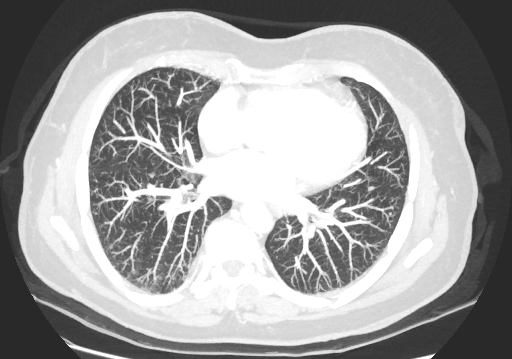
CT of the chest with intravenous contrast, axial maximum intensity projection, 11 mm slab, lung window.
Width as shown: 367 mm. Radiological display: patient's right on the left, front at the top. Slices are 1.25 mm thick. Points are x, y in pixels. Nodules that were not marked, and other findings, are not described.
- Findings: This projection shows two pulmonary nodules. (1) 7 by 4 mm lesion in the left lung, at (371, 188). (2) 3 mm lung nodule in the left lung, at (390, 214).